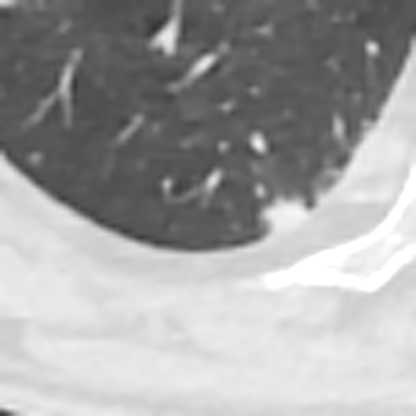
CT of the lungs, series of four magnified axial images, cranial to caudal, lung window settings.
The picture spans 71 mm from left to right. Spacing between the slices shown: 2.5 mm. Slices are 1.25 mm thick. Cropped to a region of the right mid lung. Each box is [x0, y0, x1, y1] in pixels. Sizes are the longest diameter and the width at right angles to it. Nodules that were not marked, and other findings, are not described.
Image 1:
There is a solid pulmonary nodule in the mid zone of the right lung, measuring about 0.8 x 0.5 cm. Location on the image: [263, 199, 311, 234].
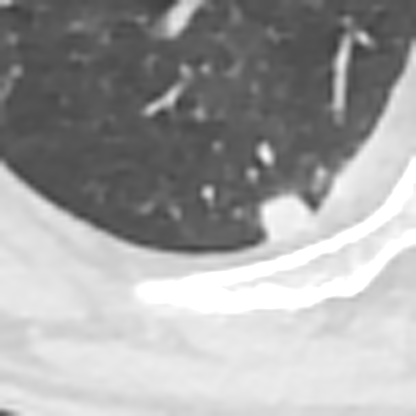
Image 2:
It measures about 1.0 x 0.9 cm on this slice. Its bounding box is [257, 197, 316, 245].
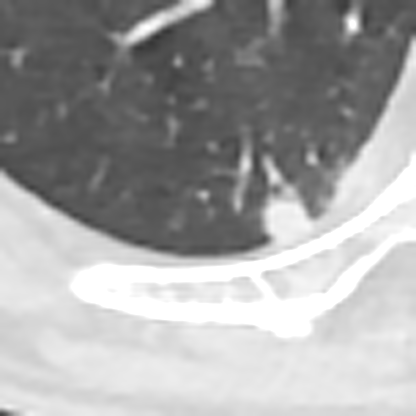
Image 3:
It measures about 1.0 x 0.9 cm on this slice. It is dense throughout, with no ground-glass part. Location on the image: [263, 186, 311, 245].
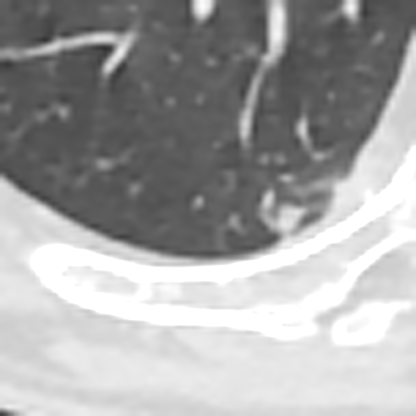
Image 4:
At this level it is about 0.6 x 0.5 cm. It is larger on the slices above. Its bounding box is [279, 208, 305, 238].
Impression: Solid pulmonary nodule in the right mid zone. It is 1.0 x 0.9 cm at its widest and spans 11 mm craniocaudally.